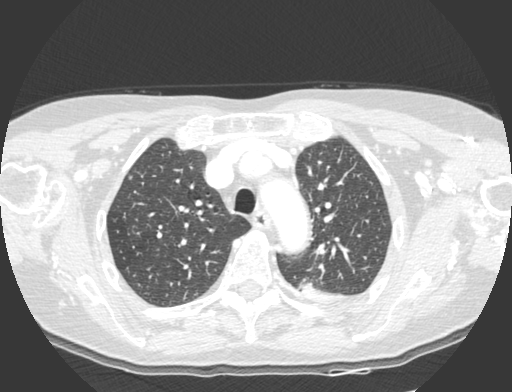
Thoracic CT with intravenous contrast, five axial slices from top to bottom, lung window (level -600, width 1500 HU).
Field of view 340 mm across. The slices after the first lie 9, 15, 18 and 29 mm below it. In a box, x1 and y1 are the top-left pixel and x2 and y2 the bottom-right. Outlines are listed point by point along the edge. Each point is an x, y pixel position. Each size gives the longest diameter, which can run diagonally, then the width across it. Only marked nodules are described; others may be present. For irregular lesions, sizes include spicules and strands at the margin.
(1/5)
There is a band-like opacity in the left upper zone, posteriorly, measuring about 28 by 8 mm. It is larger on the slices below. Outline: 302,285 302,291 306,294 316,296 342,295 317,289 312,285 312,283.
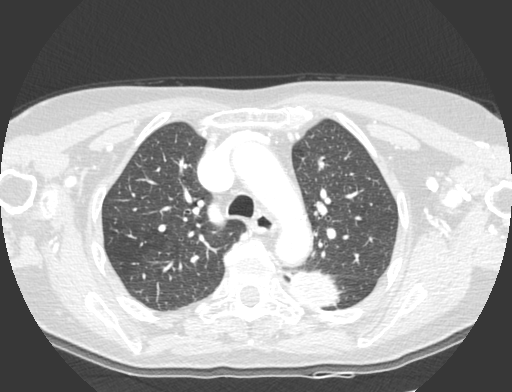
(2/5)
There is a solid mass in the upper zone of the left lung, posterior, measuring about 37 by 27 mm. It is of uniform soft-tissue density and hides the vessels within it. Outline: 290,275 290,284 287,290 302,307 316,310 321,306 335,305 335,301 339,299 338,295 340,292 327,275 320,272 308,273 304,271.
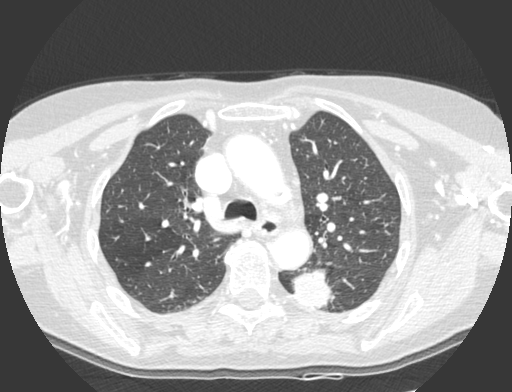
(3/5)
Solid lung nodule in the upper zone of the left lung, posteriorly, about 30 by 28 mm. Its outline runs through 324,269 319,269 311,274 305,273 294,280 295,294 293,298 296,301 318,309 326,305 329,298 334,298 330,294 330,289 323,281 325,277.
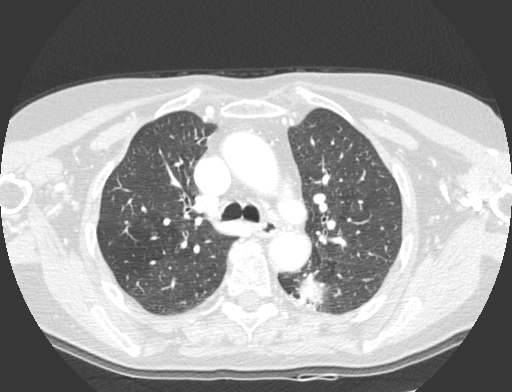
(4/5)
A solid lung nodule is seen in the upper zone of the left lung, posteriorly; it measures about 24 by 20 mm on this slice. Outline: 307,276 299,285 298,302 302,305 303,304 308,309 315,311 319,305 323,305 325,288 319,283 315,282 312,277.
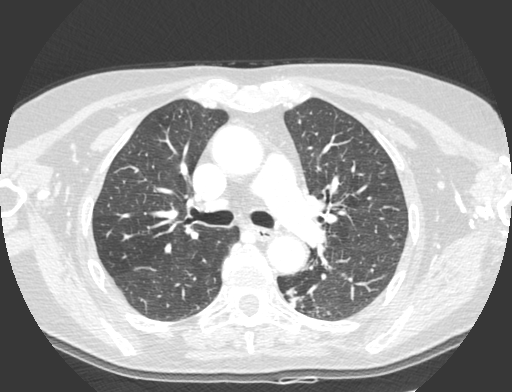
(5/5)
This slice shows a cluster of touching nodules or irregular nodule of about 14 by 9 mm in the left lung, posterior. Position: x1=287 y1=287 x2=300 y2=308.
Impression: These slices show multiple lesions in the left lung.